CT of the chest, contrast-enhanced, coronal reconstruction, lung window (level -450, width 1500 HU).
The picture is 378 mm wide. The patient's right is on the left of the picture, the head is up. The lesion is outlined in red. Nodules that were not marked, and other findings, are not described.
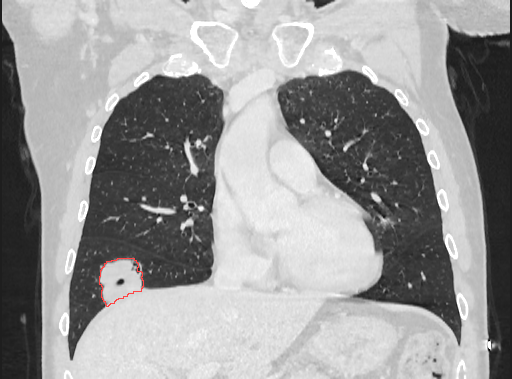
On this image: A solid mass is seen in the right lower lung; it measures about 3.9 x 3.2 cm on this plane.
IMPRESSION: Solid mass in the right lower zone, 3.9 cm.